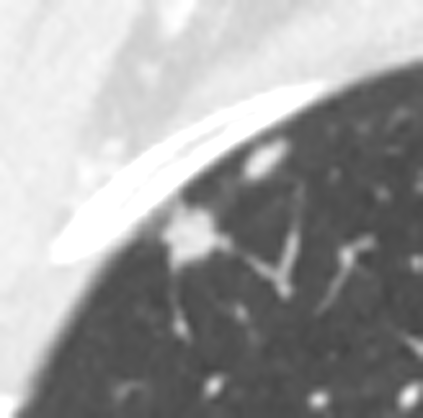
Chest CT, enlarged sagittal reformatted image, lung window (level -600, width 1500 HU).
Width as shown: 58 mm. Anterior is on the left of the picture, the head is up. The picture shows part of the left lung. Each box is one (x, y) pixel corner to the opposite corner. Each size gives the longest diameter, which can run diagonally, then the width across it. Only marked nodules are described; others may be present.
On this image: There are two pulmonary nodules on this plane. (1) Solid nodule, 0.8 x 0.7 cm, in the left lung, within (169, 213) to (216, 263). (2) Nodule, 0.6 x 0.4 cm, in the left lung, within (252, 147) to (286, 175).
Summary: Two pulmonary nodules, the largest 0.8 cm on this plane.